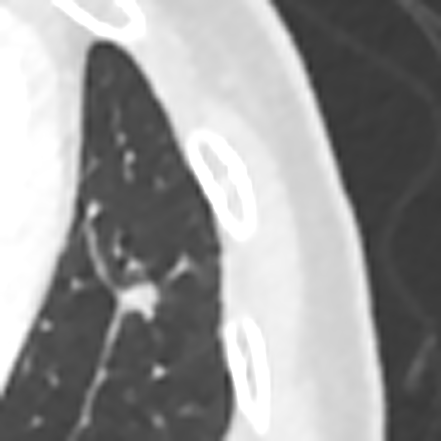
Chest CT, three enlarged axial slices from top to bottom, lung window settings.
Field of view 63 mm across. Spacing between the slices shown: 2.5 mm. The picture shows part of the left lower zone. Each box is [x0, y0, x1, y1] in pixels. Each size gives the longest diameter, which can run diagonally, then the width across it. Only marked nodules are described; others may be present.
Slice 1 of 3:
A solid lung nodule is seen in the left lower lung, peripheral; it measures about 0.7 x 0.5 cm on this slice. It lies within [120, 288, 162, 315].
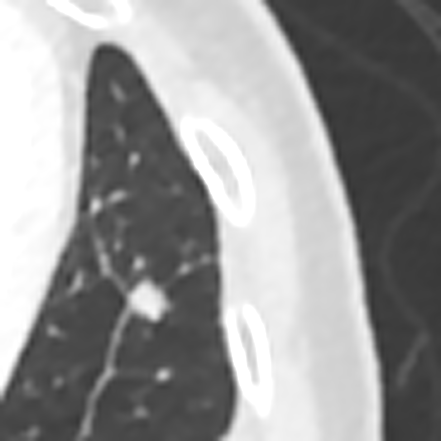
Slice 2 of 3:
There is a solid lung nodule in the lower zone of the left lung, close to the pleura, measuring about 0.6 x 0.6 cm. It is of uniform soft-tissue density and hides the vessels within it. Location on the image: [129, 283, 171, 320].
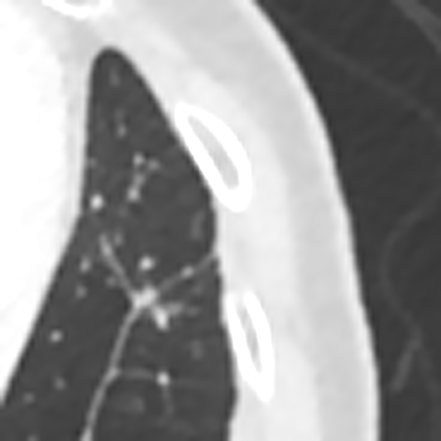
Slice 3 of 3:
There is a cluster of touching nodules or irregular nodule in the left lower lung, close to the pleura, measuring about 0.7 x 0.5 cm. Its bounding box is [134, 288, 181, 325].
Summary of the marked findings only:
Solid lung nodule in the left lower zone. It measures 0.6 x 0.6 cm on its widest slice and 8 mm from top to bottom, volume about 180 mm³.